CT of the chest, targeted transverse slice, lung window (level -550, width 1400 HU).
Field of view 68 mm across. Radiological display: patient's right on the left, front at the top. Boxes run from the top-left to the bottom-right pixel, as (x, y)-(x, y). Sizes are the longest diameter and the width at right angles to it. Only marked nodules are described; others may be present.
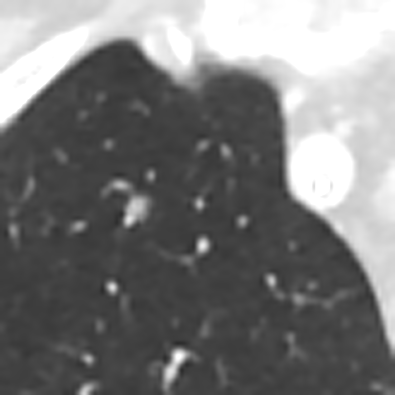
- Findings: A solid nodule is seen in the lung; it measures about 6 mm on this slice.
- Position: (125, 193)-(153, 225).